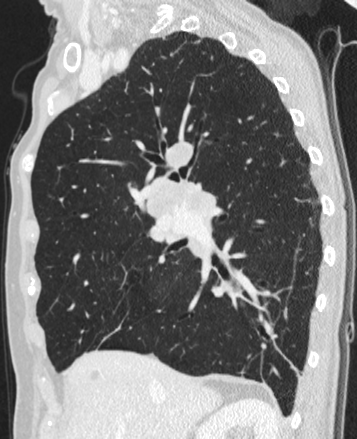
Thoracic CT, contrast-enhanced, sagittal reformatted image, lung window.
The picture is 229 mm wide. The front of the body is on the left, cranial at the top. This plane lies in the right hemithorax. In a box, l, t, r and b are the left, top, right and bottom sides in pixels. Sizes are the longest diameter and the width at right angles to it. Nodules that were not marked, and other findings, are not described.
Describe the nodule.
This plane shows a solid lung nodule of about 19 x 16 mm in the upper zone of the right lung.
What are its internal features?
It is dense throughout, with no ground-glass part.
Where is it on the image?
Position: l=167, t=143, r=192, b=166.